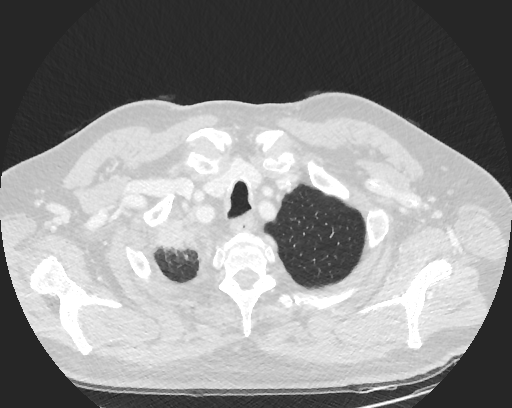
CT of the chest with intravenous contrast, four axial slices from top to bottom, lung window (level -500, width 1500 HU).
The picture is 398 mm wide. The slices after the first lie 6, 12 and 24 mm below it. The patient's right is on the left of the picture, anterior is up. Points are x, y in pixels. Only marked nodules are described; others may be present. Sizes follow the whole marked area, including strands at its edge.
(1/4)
There is a solid mass in the apical zone of the right lung, anteriorly, measuring about 35 x 26 mm. It is larger on the slices below. Location on the image: (174, 235).
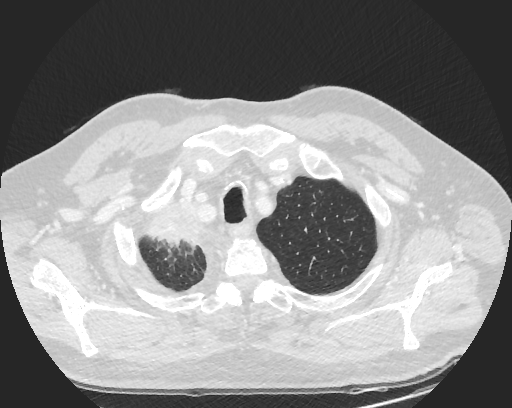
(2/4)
It measures about 46 x 30 mm on this slice. Position: (173, 226).
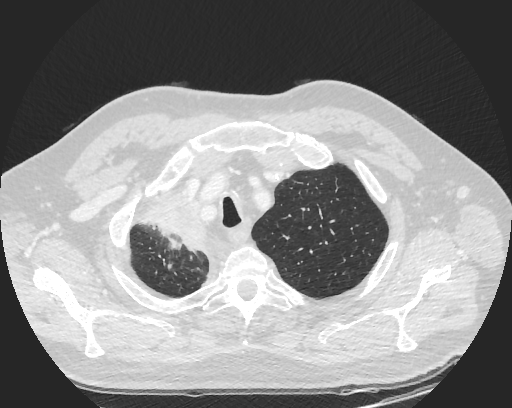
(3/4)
About 58 x 36 mm here. Position: (176, 217).
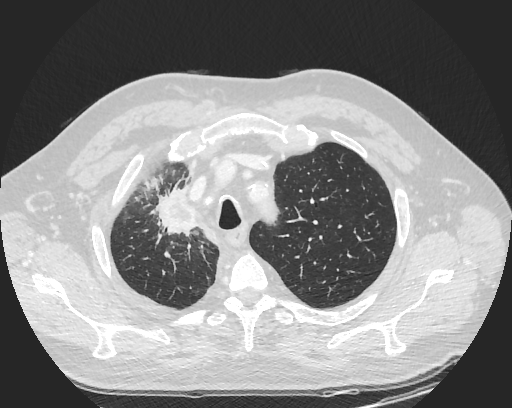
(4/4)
It measures about 76 x 40 mm on this slice. Position: (178, 218).
Summary: Solid mass in the right apical zone, up to 76 mm on these images.